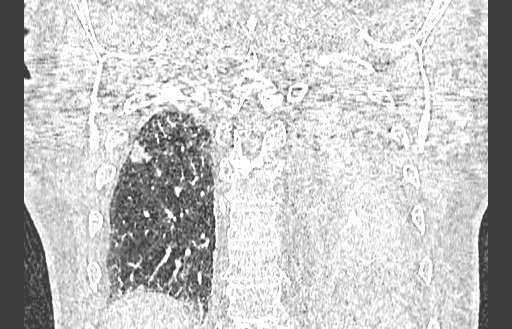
Thoracic CT, contrast-enhanced, coronal reformatted image, lung window settings.
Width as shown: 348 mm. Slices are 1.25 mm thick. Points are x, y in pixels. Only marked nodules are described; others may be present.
Description: A solid nodule is seen in the right lung; it measures about 1.5 x 1.3 cm on this plane. It lies at (137, 154).
Summary: Solid nodule in the right lung, 1.5 cm.